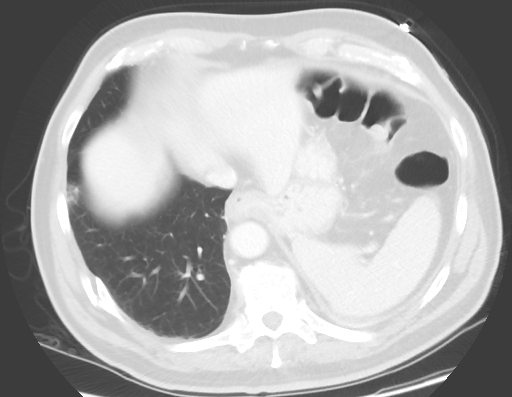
CT of the chest, whole-chest slice followed by magnified views.
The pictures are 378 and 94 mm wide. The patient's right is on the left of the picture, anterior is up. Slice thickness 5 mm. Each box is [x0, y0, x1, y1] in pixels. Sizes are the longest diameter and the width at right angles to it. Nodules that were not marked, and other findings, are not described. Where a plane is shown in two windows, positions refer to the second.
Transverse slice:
This slice shows a lesion of about 18 x 9 mm in the lower zone of the right lung, against the costal pleura. It lies within [67, 184, 77, 207].
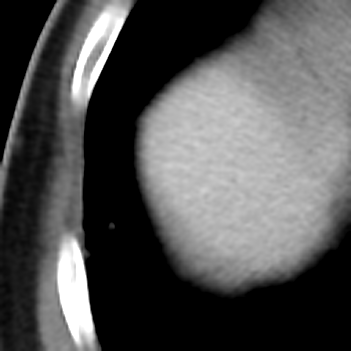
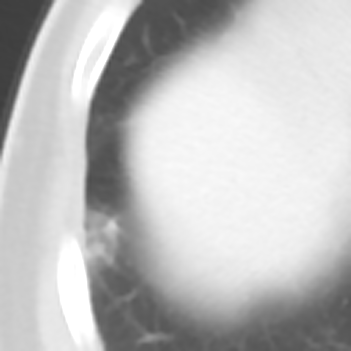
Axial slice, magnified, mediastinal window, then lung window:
This slice shows an ovoid lesion of about 18 x 9 mm in the right lower zone, abutting the pleura. It lies within [86, 210, 115, 275].
Summary: Lesion in the right lower lung, up to 18 mm on these images.